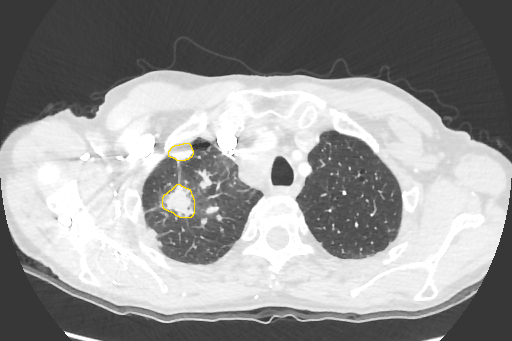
CT of the lungs, contrast-enhanced, axial slice, lung window settings.
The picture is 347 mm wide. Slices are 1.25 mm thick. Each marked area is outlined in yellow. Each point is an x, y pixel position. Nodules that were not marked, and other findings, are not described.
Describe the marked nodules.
There are two pulmonary nodules on this slice. (1) 23 by 21 mm solid nodule in the right upper lobe, at (180, 201). (2) Solid nodule, 16 by 10 mm, in the right upper lobe, anteriorly, at (182, 152).